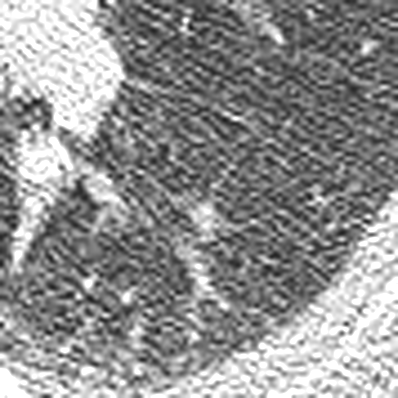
CT of the lungs, axial slice, magnified, lung window (level -600, width 1500 HU).
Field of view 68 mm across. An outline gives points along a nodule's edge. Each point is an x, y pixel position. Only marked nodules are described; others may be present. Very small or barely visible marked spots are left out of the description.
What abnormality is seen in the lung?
This slice shows a subsolid nodule of about 8 by 5 mm in the lung.
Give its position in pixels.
Its outline runs through 199,197 192,205 192,223 203,240 212,240 218,213 212,202.